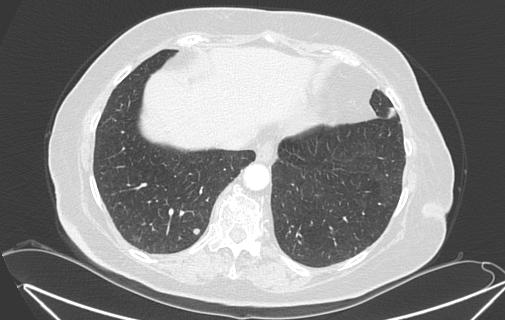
CT of the lungs, contrast-enhanced, whole-chest slice followed by magnified views.
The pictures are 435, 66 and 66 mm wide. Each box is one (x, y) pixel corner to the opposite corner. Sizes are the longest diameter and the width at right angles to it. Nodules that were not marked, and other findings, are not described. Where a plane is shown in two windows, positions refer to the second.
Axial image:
This slice shows a nodule of about 0.7 x 0.6 cm in the right lower lung, posterior. Its bounding box is (193, 228) to (201, 235).
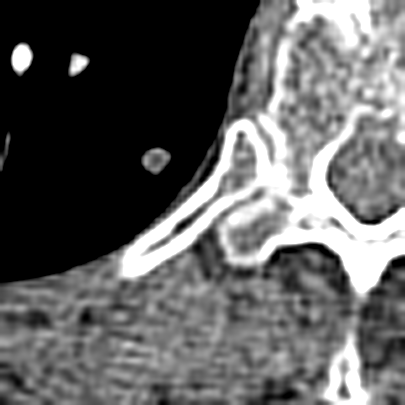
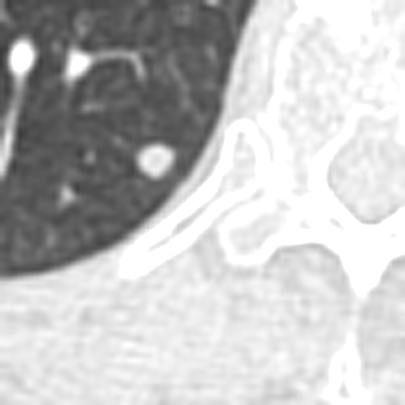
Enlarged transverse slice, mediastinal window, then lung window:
About 0.7 x 0.6 cm here. It lies within (137, 142) to (183, 181).
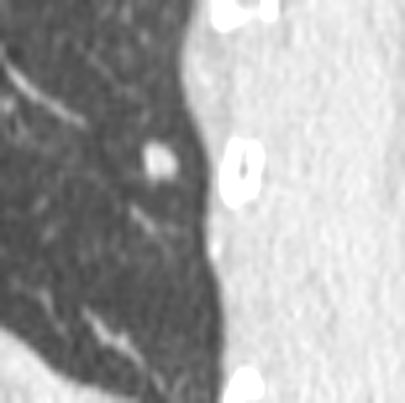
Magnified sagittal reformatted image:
The nodule measures about 0.8 x 0.6 cm here. Position: (143, 140) to (181, 182).
Summary: Nodule in the right lower lung. It measures 0.7 x 0.6 cm on its widest slice and 7 mm from top to bottom, volume about 170 mm³.